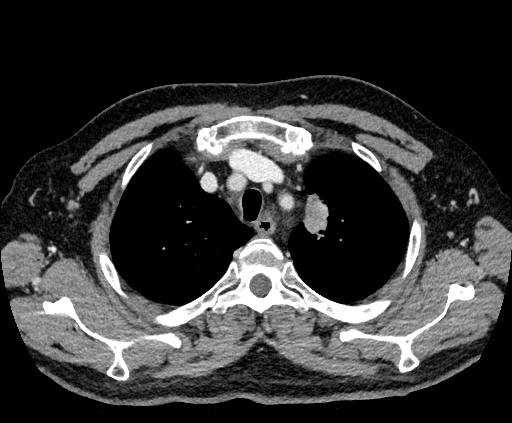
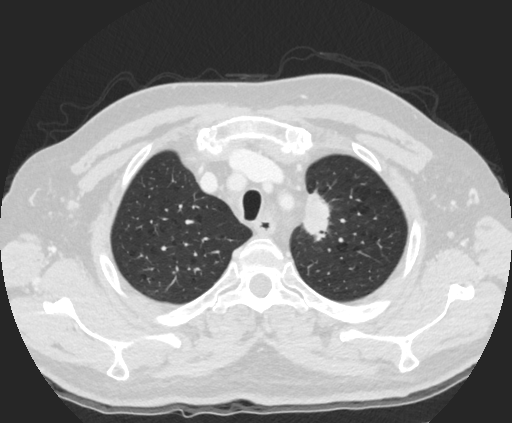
Chest CT with intravenous contrast, axial slice through the upper lungs, shown in a soft-tissue window and a lung window.
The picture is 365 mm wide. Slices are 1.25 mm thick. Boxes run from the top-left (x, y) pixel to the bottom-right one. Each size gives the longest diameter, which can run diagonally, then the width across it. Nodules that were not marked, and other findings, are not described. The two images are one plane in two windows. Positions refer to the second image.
On this image: This slice shows a solid mass of about 3.3 x 1.9 cm in the left upper zone, against the mediastinum or hilum. On the soft-tissue window it remains visible, about 90 HU. Its bounding box is (303, 194) to (328, 240).
IMPRESSION: Solid mass in the left upper zone, 3.3 cm.